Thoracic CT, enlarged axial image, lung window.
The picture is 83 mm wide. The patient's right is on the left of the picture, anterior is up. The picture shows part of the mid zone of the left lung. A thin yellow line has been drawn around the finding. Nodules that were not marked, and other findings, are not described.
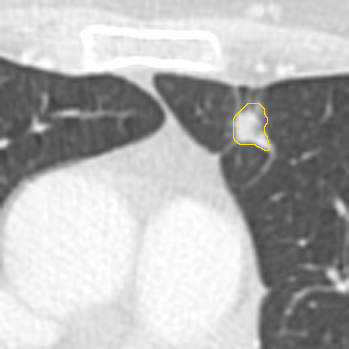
Findings: There is a solid nodule in the left mid zone, measuring about 11 by 9 mm.